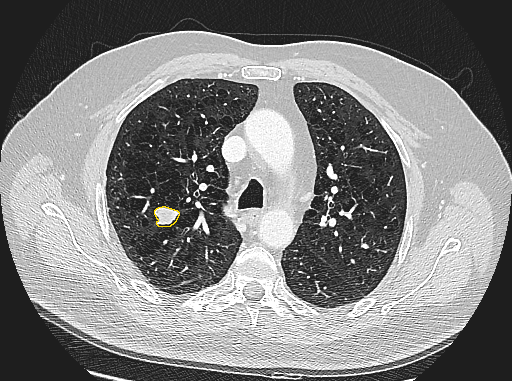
Thoracic CT, contrast-enhanced, transverse slice, lung window settings.
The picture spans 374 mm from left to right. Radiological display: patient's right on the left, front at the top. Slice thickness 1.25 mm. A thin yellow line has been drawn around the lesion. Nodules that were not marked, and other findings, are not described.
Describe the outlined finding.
A solid nodule is seen in the right upper zone, away from the chest wall; it measures about 17 x 15 mm on this slice.